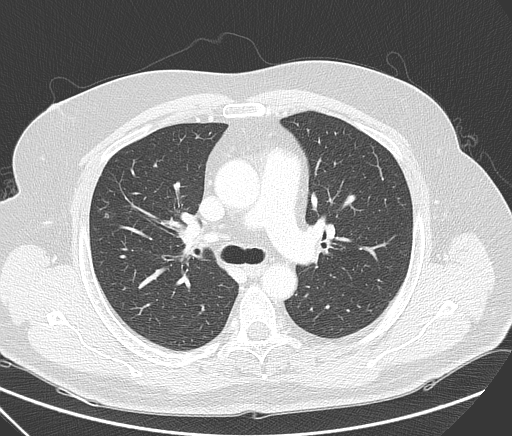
CT of the lungs, contrast-enhanced, an overview slice, then enlarged views.
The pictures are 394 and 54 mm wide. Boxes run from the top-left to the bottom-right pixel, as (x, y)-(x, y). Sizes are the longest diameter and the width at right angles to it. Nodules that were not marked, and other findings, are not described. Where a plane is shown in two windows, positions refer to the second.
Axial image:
There is a pulmonary nodule in the right lung, measuring about 5 mm. Location on the image: (103, 212)-(109, 218).
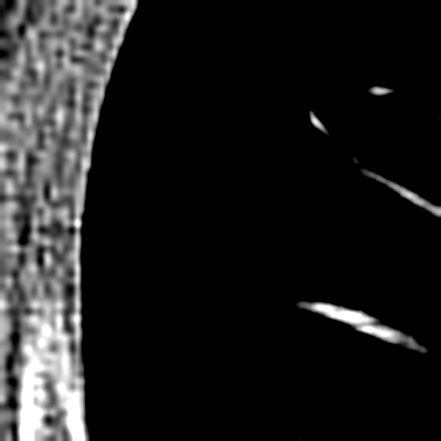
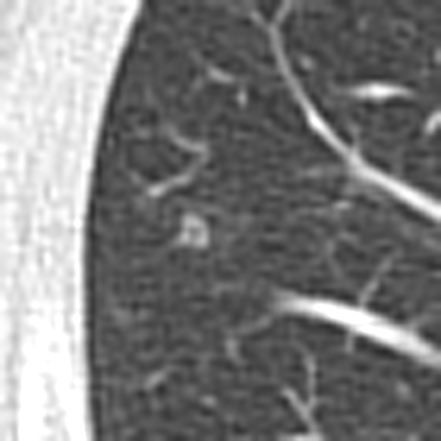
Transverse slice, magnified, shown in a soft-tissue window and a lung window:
Pulmonary nodule in the right lung, about 5 mm. Location on the image: (170, 208)-(211, 251).
Conclusion: Pulmonary nodule in the right lung, up to 5 mm on these images.